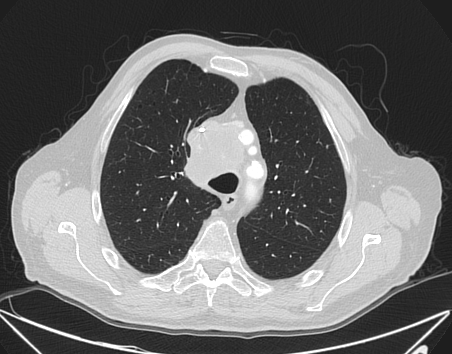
Chest CT, contrast-enhanced, axial slice, lung window.
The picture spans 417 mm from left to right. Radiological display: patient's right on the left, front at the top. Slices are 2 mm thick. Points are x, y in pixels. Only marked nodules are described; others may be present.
FINDINGS: A nodule is seen in the upper zone of the left lung, peripheral; it measures about 0.4 x 0.3 cm on this slice. Position: (327, 146).
Conclusion: Left upper lung: nodule, 0.4 cm.